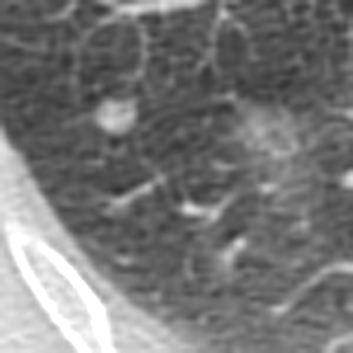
Thoracic CT, five magnified axial slices from top to bottom, lung window.
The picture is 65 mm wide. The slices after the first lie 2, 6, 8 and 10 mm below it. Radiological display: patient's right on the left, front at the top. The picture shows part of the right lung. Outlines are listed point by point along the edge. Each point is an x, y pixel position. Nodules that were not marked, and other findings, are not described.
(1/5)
There is a solid pulmonary nodule in the right lung, measuring about 8 mm. Its outline runs through 105,104 99,124 115,135 129,135 140,119 140,106.
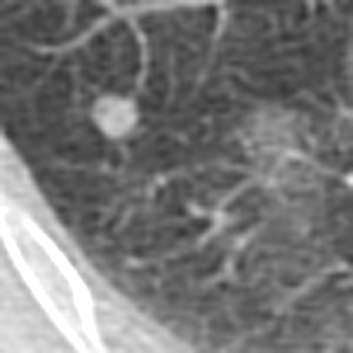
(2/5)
It measures about 8 mm on this slice. It is of uniform soft-tissue density and hides the vessels within it. Its outline runs through 106,99 95,120 106,135 126,134 138,117 135,106 124,99.
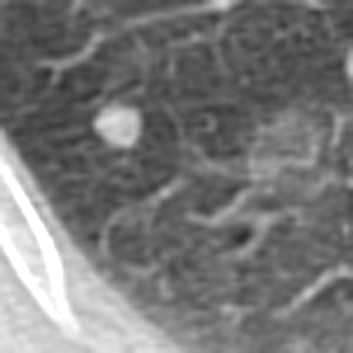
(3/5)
About 9 mm here. Its outline runs through 110,104 99,120 100,135 116,145 134,144 139,118.
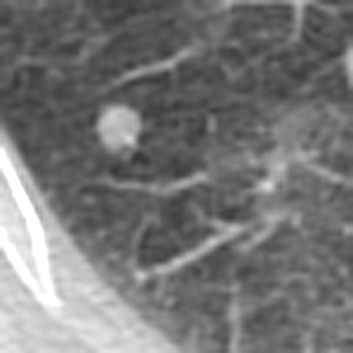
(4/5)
The pulmonary nodule measures about 9 mm here. Its outline runs through 108,108 99,128 119,154 125,145 135,143 140,120 125,109.
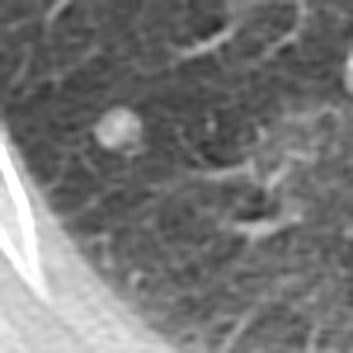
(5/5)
It measures about 9 x 7 mm on this slice. Outline: 139,114 119,109 100,123 99,138 107,145 125,144 129,136 144,130.
IMPRESSION: Solid pulmonary nodule in the right lung, up to 9 mm on these images.